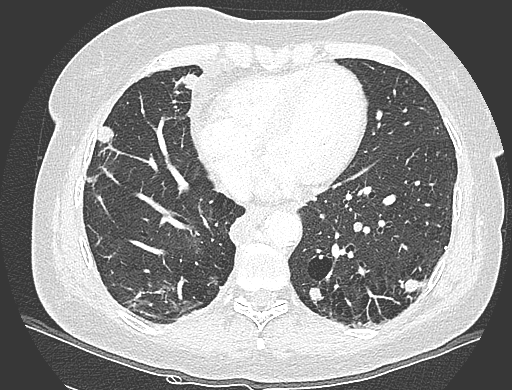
Chest CT with intravenous contrast, seven axial slices from top to bottom, lung window settings.
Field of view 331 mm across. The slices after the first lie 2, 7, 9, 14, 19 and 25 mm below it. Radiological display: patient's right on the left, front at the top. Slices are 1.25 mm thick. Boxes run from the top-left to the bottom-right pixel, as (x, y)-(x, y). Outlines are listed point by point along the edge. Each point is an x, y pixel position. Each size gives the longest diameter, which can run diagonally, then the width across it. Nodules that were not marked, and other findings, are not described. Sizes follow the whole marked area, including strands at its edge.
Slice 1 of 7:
This slice shows at least six nodules. (1) 12 x 11 mm pulmonary nodule in the basal zone of the right lung, anteriorly, in contact with the chest wall pleura, within (98, 125)-(114, 142). (2) Pulmonary nodule, 11 x 9 mm, in the right basal zone, anteriorly, within (184, 74)-(197, 90). (3) Pulmonary nodule, 9 mm, in the left lower lung, posteriorly, within (309, 289)-(321, 300). (4) 7 mm pulmonary nodule in the left lower zone, surrounded by aerated lung, within (354, 222)-(362, 232). (5) Cluster of touching nodules or irregular nodule, 16 x 10 mm, in the left lower zone, posteriorly, abutting the pleura, within (405, 279)-(428, 292). (6) Pulmonary nodule, 3 mm, in the left lower lung, abutting the pleura, at (446, 247).
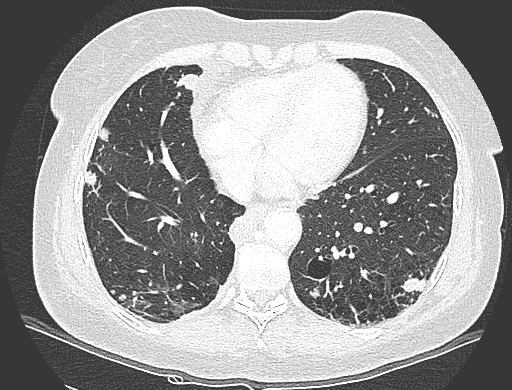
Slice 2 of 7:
There are seven pulmonary nodules on this slice. (1) Pulmonary nodule, 11 x 8 mm, in the right basal lung, against the costal pleura, within (85, 171)-(96, 186). (2) 8 mm pulmonary nodule in the basal zone of the right lung, anterior, within (99, 129)-(108, 140). (3) Solid pulmonary nodule, 6 mm, in the basal zone of the right lung, posteriorly, within (118, 294)-(126, 301). (4) 15 x 11 mm pulmonary nodule in the right basal zone, anterior, within (177, 74)-(198, 90). (5) Pulmonary nodule, 5 mm, in the left lower lung, posterior, within (312, 290)-(319, 298). (6) Pulmonary nodule, 6 mm, in the left lower zone, away from the chest wall, within (354, 223)-(363, 232). (7) Solid pulmonary nodule, 16 x 11 mm, in the left lower zone, posteriorly, in contact with the chest wall pleura, within (404, 276)-(426, 292).
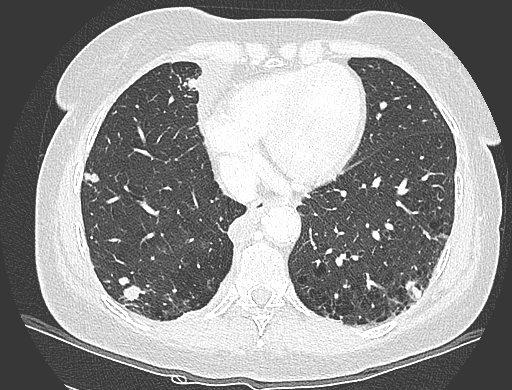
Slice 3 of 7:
At least five nodules are seen on this slice. (1) Pulmonary nodule, 11 x 7 mm, in the basal zone of the right lung, within (84, 173)-(99, 182). (2) 7 mm solid pulmonary nodule in the right basal lung, posteriorly, within (119, 277)-(129, 286). (3) 12 x 11 mm solid pulmonary nodule in the right basal zone, posterior, within (123, 284)-(140, 301). (4) 8 mm pulmonary nodule in the right basal lung, anteriorly, within (188, 78)-(196, 88). (5) 13 x 9 mm cluster of touching nodules or irregular nodule in the left lower zone, posteriorly, within (405, 281)-(422, 298).
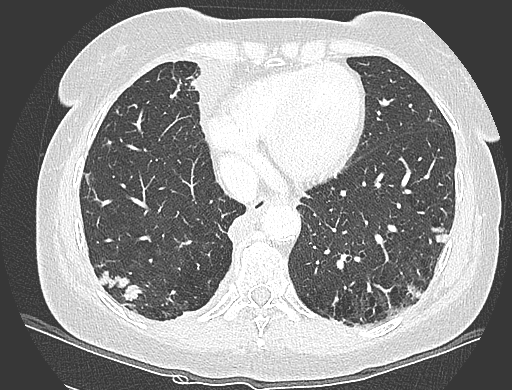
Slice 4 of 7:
This slice shows at least four nodules. (1) 20 x 12 mm irregular nodule or cluster of touching nodules in the basal zone of the right lung, posteriorly, in contact with the chest wall pleura, within (99, 271)-(130, 288). (2) Solid pulmonary nodule, 13 x 10 mm, in the basal zone of the right lung, posterior, in contact with the chest wall pleura, within (124, 285)-(142, 301). (3) 11 x 6 mm cluster of touching nodules or irregular nodule in the left lower lung, posteriorly, within (408, 286)-(421, 298). (4) 14 x 10 mm cluster of touching nodules or irregular nodule in the left lower lung, within (431, 227)-(449, 243).
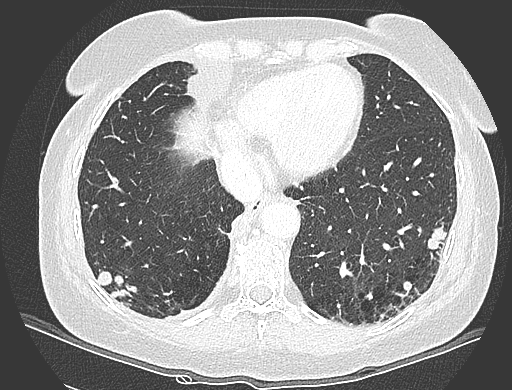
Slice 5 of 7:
At least four nodules are seen on this slice. (1) 10 x 10 mm solid pulmonary nodule in the basal zone of the right lung, posteriorly, against the costal pleura, within (99, 271)-(112, 285). (2) 18 x 14 mm cluster of touching nodules or irregular nodule in the right basal zone, posteriorly, against the costal pleura, outline (114, 277) (118, 285) (122, 284) (127, 289) (113, 292) (113, 296) (121, 298) (126, 295) (129, 296) (128, 290) (136, 292) (135, 286) (124, 285) (121, 276) (117, 275). (3) 7 mm solid pulmonary nodule in the lower zone of the left lung, posteriorly, within (403, 281)-(412, 290). (4) 17 x 10 mm pulmonary nodule in the left lower zone, abutting the pleura, within (427, 226)-(447, 249).
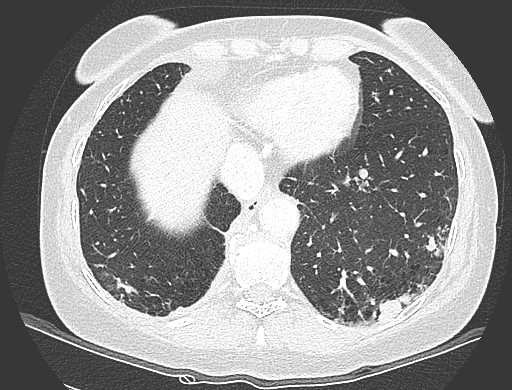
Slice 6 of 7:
At least four nodules are seen on this slice. (1) 8 x 6 mm solid pulmonary nodule in the basal zone of the right lung, posteriorly, within (125, 286)-(136, 293). (2) 8 mm pulmonary nodule in the left basal zone, within (359, 168)-(368, 179). (3) Solid pulmonary nodule, 27 x 14 mm, in the left basal lung, posterior, abutting the pleura, within (378, 293)-(411, 321). (4) 13 x 7 mm cluster of touching nodules or irregular nodule in the left lower lung, within (426, 238)-(439, 256).
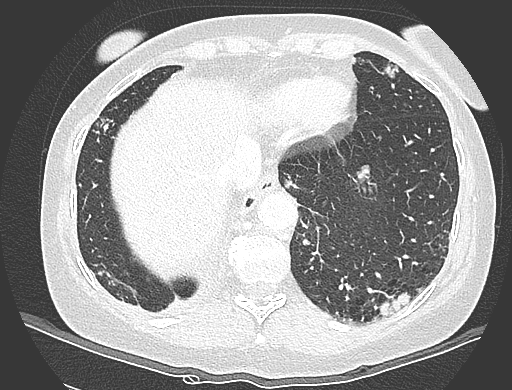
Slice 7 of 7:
Seven nodules are seen on this slice. (1) Pulmonary nodule, 4 mm, in the right basal lung, posterior, at (100, 273). (2) 8 x 6 mm pulmonary nodule, within (284, 179)-(293, 189). (3) Pulmonary nodule, 6 mm, in the basal zone of the left lung, within (303, 239)-(311, 245). (4) 11 x 7 mm pulmonary nodule in the basal zone of the left lung, within (358, 165)-(369, 178). (5) Pulmonary nodule, 9 mm, in the left basal lung, anteriorly, within (385, 66)-(396, 78). (6) 22 x 10 mm solid pulmonary nodule in the basal zone of the left lung, posteriorly, within (380, 293)-(411, 315). (7) Pulmonary nodule, 4 mm, in the left basal zone, posteriorly, abutting the pleura, at (419, 290).
IMPRESSION: These slices show multiple nodules in both lungs.